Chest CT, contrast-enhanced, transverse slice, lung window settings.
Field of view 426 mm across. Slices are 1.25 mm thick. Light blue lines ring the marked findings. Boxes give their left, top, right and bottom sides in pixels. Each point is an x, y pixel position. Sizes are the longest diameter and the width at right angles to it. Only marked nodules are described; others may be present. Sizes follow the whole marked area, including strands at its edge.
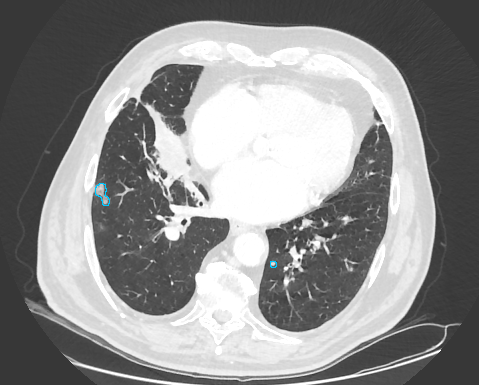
FINDINGS: This slice shows at least two nodules. (1) 19 x 10 mm irregular nodule or cluster of touching nodules in the right lower zone, within left=96, top=184, right=108, bottom=204. (2) 5 mm nodule in the lower zone of the left lung, at (273, 264).
Summary: Multiple pulmonary nodules in both lungs, up to 19 mm here.